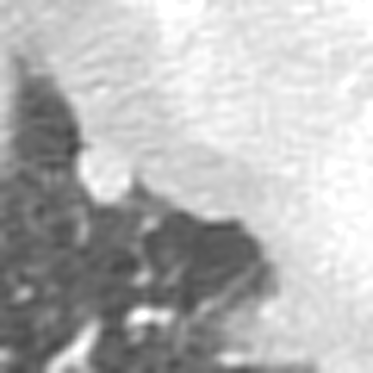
Chest CT, axial image, magnified, lung window (level -600, width 1600 HU).
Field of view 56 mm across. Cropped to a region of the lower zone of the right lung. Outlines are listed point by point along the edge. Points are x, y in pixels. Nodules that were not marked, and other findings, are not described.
FINDINGS: A solid nodule is seen in the right lower zone; it measures about 9 x 7 mm on this slice. Its edge follows 84,156 82,184 103,204 123,202 134,183 128,169 114,156.